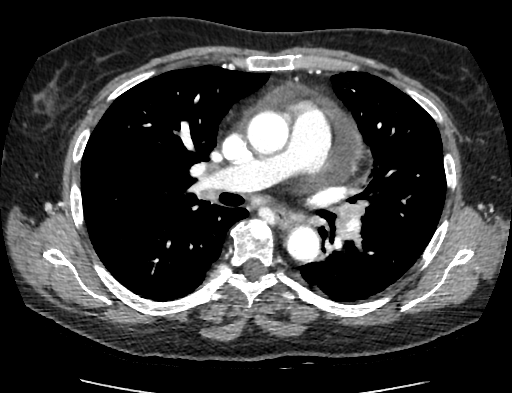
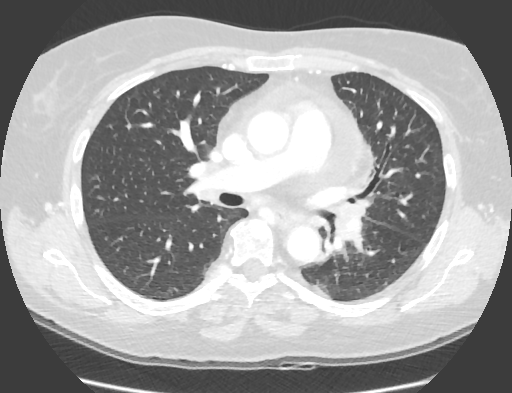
Thoracic CT with intravenous contrast, axial image, shown in a soft-tissue window and a lung window.
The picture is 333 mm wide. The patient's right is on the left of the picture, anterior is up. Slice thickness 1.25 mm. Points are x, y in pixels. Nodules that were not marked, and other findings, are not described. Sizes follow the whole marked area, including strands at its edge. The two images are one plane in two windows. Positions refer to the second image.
Irregularly shaped solid lung mass in the left mid lung, abutting the mediastinal or hilar structures, about 37 x 32 mm. It is of uniform soft-tissue density and hides the vessels within it. It is of soft-tissue attenuation, about 120 HU. Position: (348, 215).